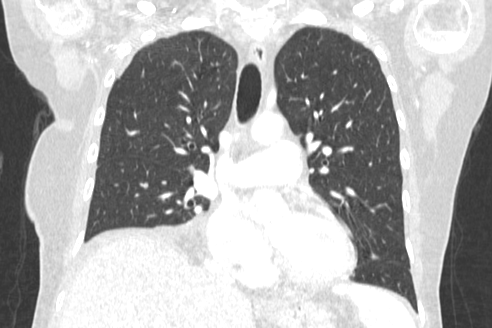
CT of the lungs with intravenous contrast, coronal reformatted image, lung window.
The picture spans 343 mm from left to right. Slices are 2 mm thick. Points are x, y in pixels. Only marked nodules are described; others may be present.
There is a nodule in the right lung, measuring about 0.5 x 0.4 cm. It lies at (146, 185).